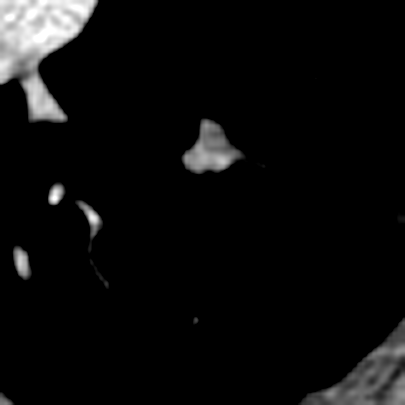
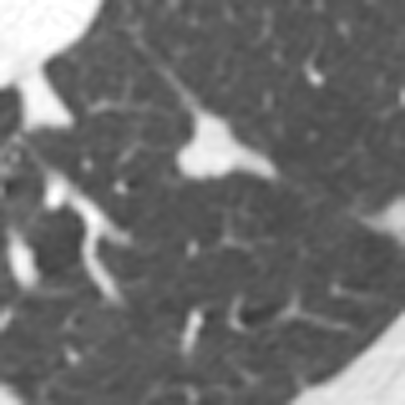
CT of the chest, axial image, magnified, shown in a soft-tissue window and a lung window.
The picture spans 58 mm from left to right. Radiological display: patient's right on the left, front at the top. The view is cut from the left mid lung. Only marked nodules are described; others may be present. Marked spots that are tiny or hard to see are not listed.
FINDINGS: This slice shows a solid nodule of about 10 by 9 mm in the mid zone of the left lung, surrounded by aerated lung. It is of uniform soft-tissue density and hides the vessels within it.
Conclusion: 10 mm solid nodule in the left mid lung.